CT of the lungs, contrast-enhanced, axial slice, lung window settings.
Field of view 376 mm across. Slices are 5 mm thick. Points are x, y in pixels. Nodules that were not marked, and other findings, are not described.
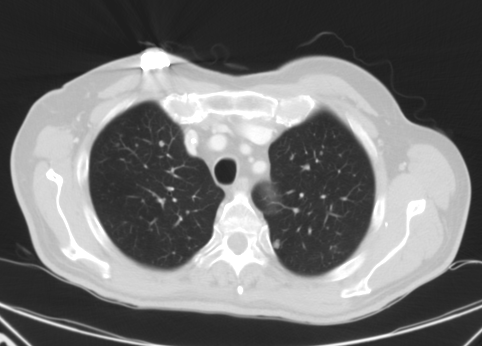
This slice shows two pulmonary nodules. (1) 6 mm nodule in the right upper lung, anteriorly, surrounded by aerated lung, at (161, 143). (2) Nodule, 8 by 5 mm, in the left upper lung, posteriorly, abutting the mediastinal or hilar structures, at (276, 245).